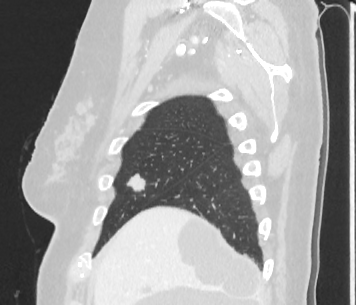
Chest CT, sagittal reformatted image, lung window (level -500, width 1500 HU).
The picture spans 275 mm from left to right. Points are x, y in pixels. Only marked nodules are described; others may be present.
This plane shows a solid nodule of about 1.6 x 1.3 cm in the lung. It is of uniform soft-tissue density and hides the vessels within it. Position: (136, 182).